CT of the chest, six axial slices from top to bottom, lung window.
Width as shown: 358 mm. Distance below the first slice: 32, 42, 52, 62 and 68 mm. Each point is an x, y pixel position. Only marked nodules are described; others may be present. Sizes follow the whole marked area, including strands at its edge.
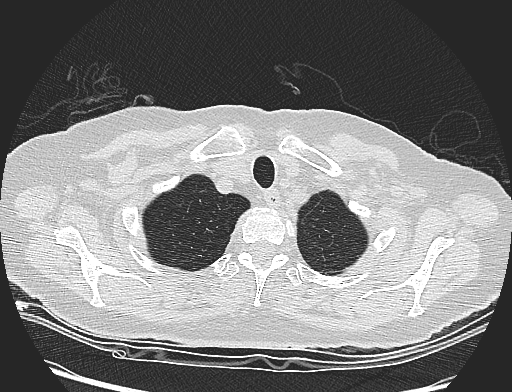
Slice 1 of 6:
No marked nodule on this slice.
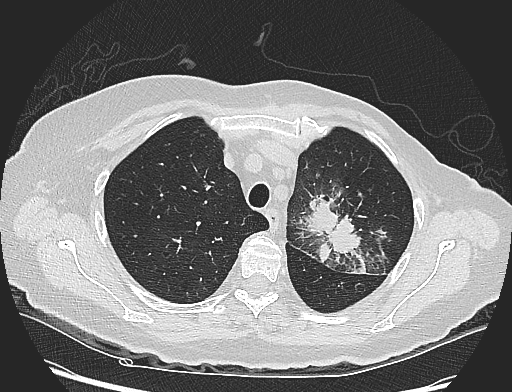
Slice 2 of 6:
Solid lung mass in the left upper lobe, about 4.1 x 2.7 cm. It is larger on the slices below. Position: (342, 241).
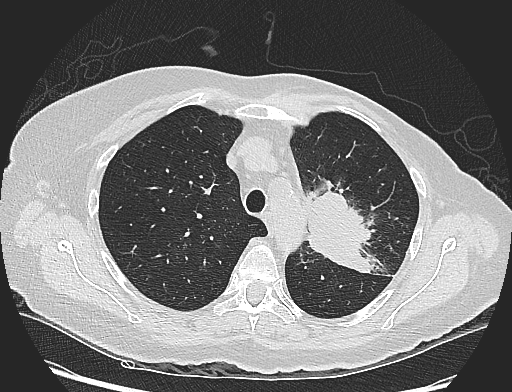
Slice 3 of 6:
A solid lung mass is seen in the left upper lobe; it measures about 7.1 x 4.7 cm on this slice. It is of uniform soft-tissue density and hides the vessels within it. It lies at (336, 233).
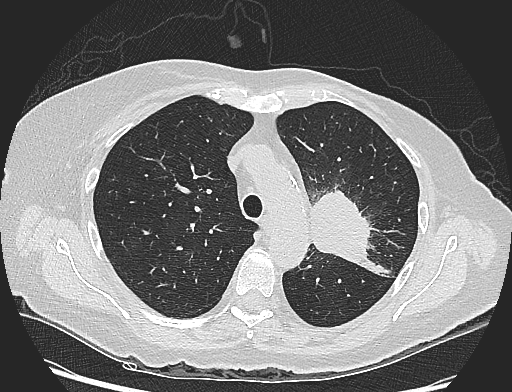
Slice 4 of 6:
There is a lobulated or irregular solid lung mass in the left upper lobe, measuring about 7.0 x 4.1 cm. Position: (337, 227).
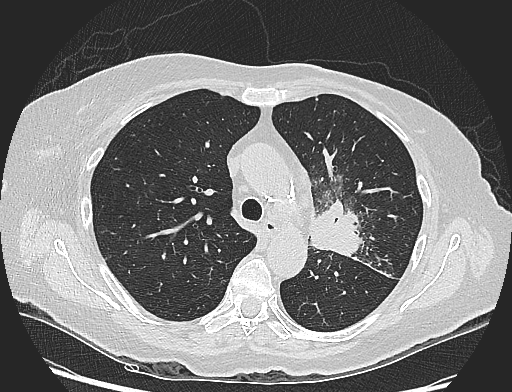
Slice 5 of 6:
This slice shows a solid lung mass of about 4.3 x 3.8 cm in the left upper lobe. Position: (333, 231).
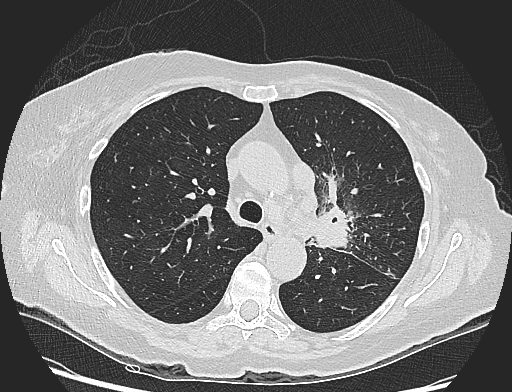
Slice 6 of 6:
A solid lung mass is seen in the left upper lobe; it measures about 3.6 x 3.6 cm on this slice. It is larger on the slices above. Location on the image: (329, 229).
Summary: Solid lung mass in the left upper lobe, up to 7.1 cm on these images.